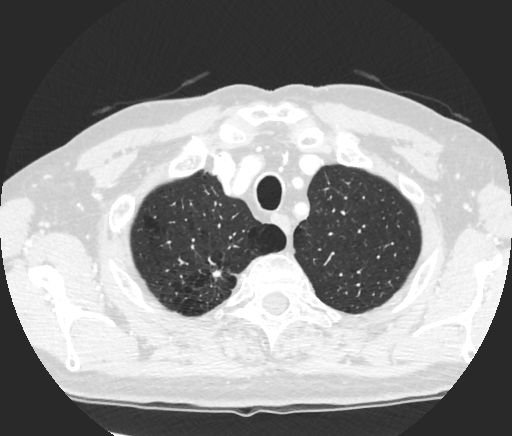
CT of the lungs with intravenous contrast, four axial slices from top to bottom, lung window (level -550, width 1400 HU).
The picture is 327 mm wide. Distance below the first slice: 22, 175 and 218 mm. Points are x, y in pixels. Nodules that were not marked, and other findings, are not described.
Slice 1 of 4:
Solid nodule in the apical zone of the right lung, posteriorly, about 6 mm. It is larger on the slices above. Position: (217, 274).
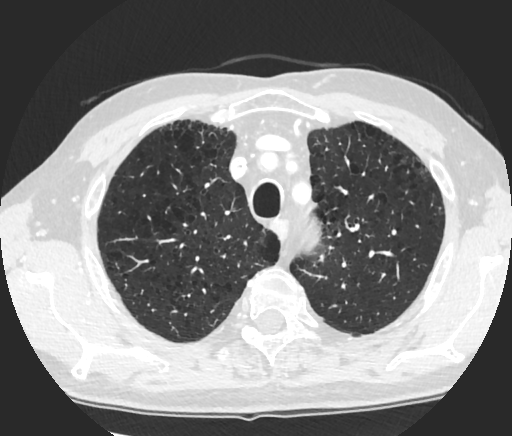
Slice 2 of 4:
No nodule is marked on this slice.
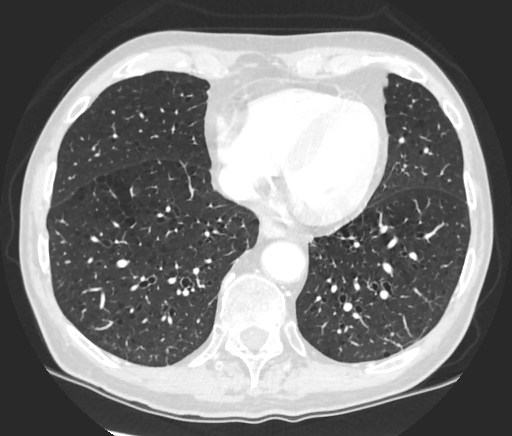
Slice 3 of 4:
No marked nodule on this slice.
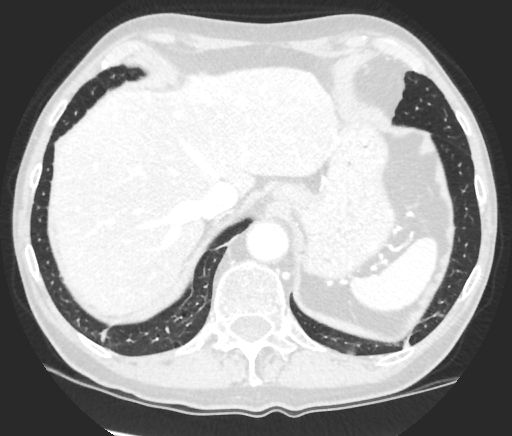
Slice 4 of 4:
No marked nodule on this slice.
Conclusion: Nodule in the apical zone of the right lung, up to 6 mm on these images.